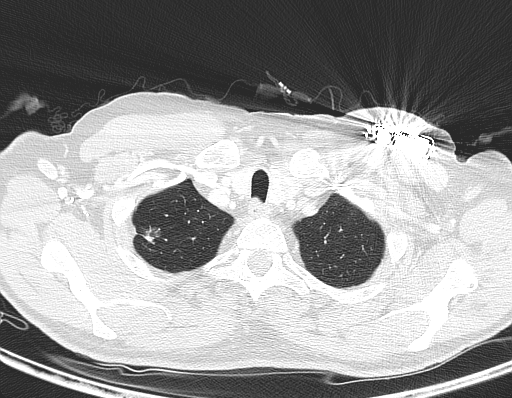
CT of the lungs, series of six axial images, cranial to caudal, lung window.
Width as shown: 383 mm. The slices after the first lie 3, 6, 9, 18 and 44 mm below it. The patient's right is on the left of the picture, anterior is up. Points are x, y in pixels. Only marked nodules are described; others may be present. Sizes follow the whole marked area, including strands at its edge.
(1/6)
Solid lung mass in the right upper lobe, about 16 by 15 mm. It is larger on the slices below. Position: (152, 233).
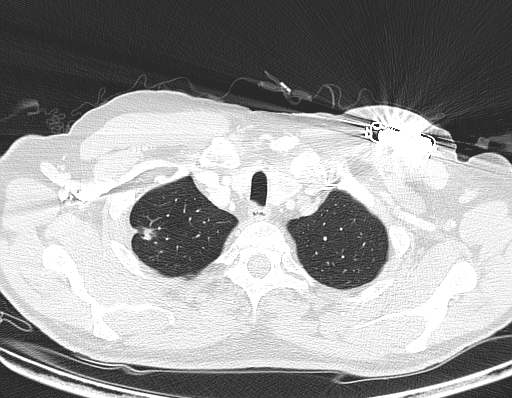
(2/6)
The lung mass measures about 16 by 13 mm here. It is larger on the slices below. Location on the image: (146, 233).
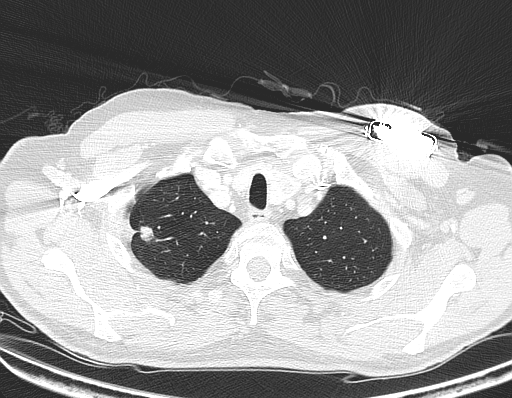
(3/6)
About 14 by 11 mm here. It is larger on the slices below. Position: (147, 234).
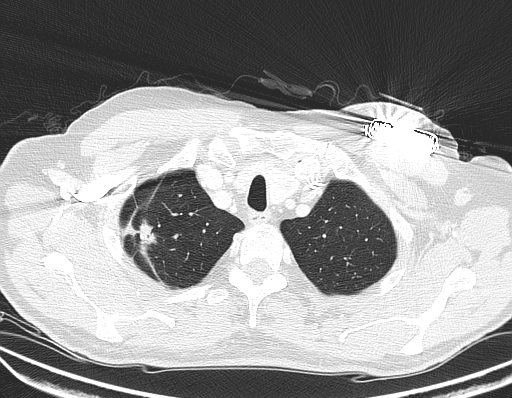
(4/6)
At this level it is about 23 by 13 mm. It is larger on the slices below. It lies at (145, 230).
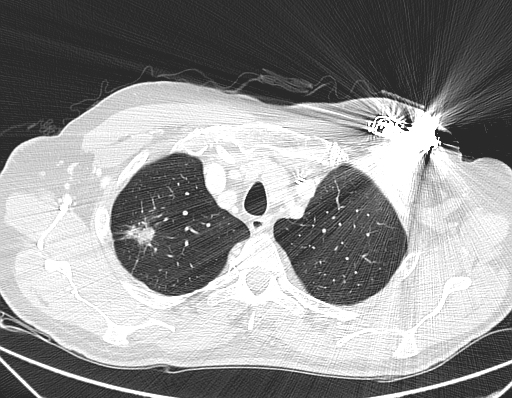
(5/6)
The lung mass measures about 29 by 19 mm here. It lies at (144, 234).
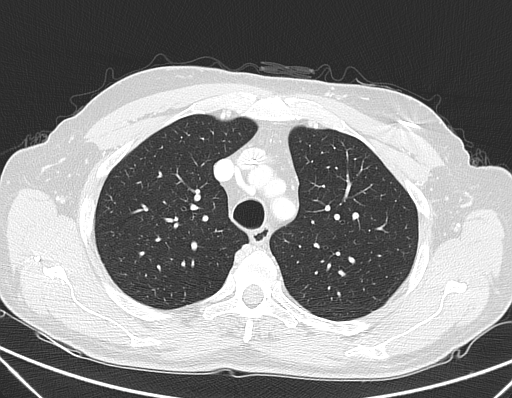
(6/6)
No nodule is marked on this slice.
Conclusion: Solid lung mass in the right upper lobe, up to 29 mm on these images.